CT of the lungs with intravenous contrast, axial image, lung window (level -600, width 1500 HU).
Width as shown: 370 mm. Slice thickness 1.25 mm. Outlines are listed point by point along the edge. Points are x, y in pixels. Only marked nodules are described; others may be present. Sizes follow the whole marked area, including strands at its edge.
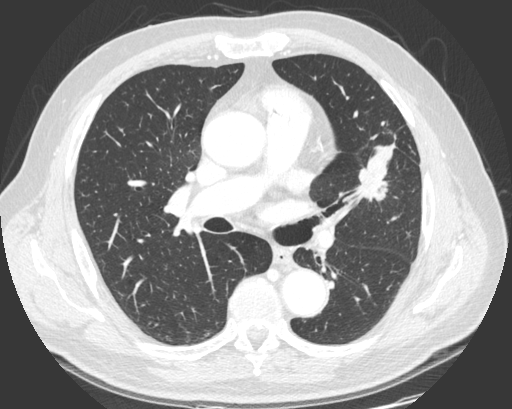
Solid mass in the left lung, about 5.4 x 2.7 cm. It is dense throughout, with no ground-glass part. Its outline runs through 393,144 377,147 367,169 361,170 362,184 344,200 358,193 358,200 384,196 386,189 380,186 386,184 381,179.